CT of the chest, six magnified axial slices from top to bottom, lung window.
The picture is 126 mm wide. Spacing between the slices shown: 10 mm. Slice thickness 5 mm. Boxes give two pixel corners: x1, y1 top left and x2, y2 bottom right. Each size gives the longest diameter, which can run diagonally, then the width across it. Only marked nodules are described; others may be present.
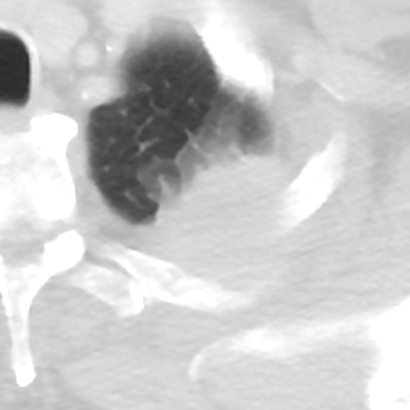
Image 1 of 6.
This slice shows a mass of about 44 x 33 mm in the lung. It lies within x1=154 y1=140 x2=284 y2=247.
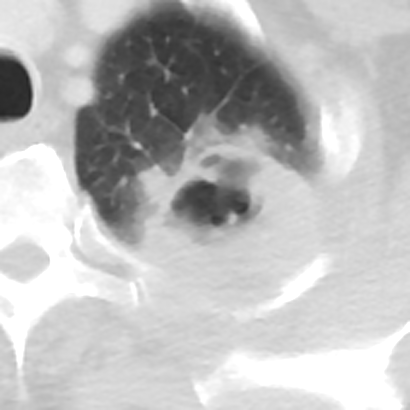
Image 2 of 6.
At this level it is about 60 x 54 mm. Position: x1=133 y1=113 x2=317 y2=281.
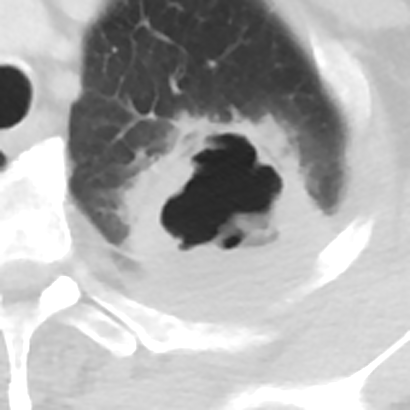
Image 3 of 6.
The mass measures about 68 x 60 mm here. It contains an air-filled cavity. Position: x1=116 y1=104 x2=334 y2=296.
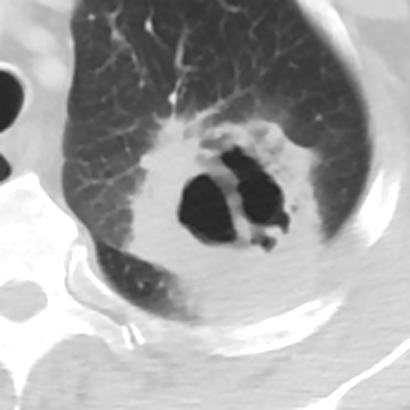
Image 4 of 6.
The mass measures about 68 x 67 mm here. It contains an air-filled cavity. Position: x1=123 y1=101 x2=325 y2=317.
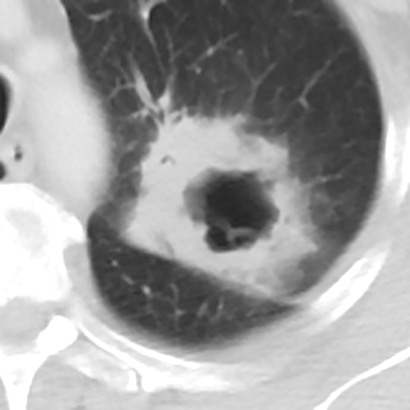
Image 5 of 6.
About 70 x 61 mm here. There is cavitation within it. It lies within x1=116 y1=109 x2=320 y2=303.
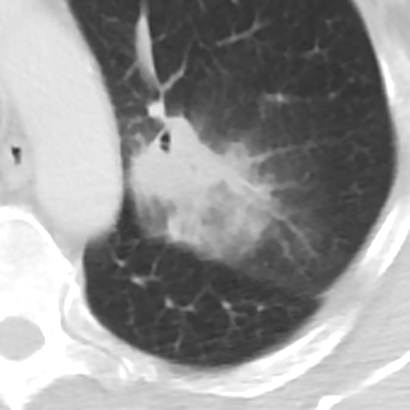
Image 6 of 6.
About 51 x 45 mm here. Location on the image: x1=130 y1=118 x2=281 y2=272.
Impression: Cavitating mass in the lung, up to 70 mm on these images. A lung mass over 3 cm is treated as cancer until proven otherwise and usually needs PET/CT and tissue sampling.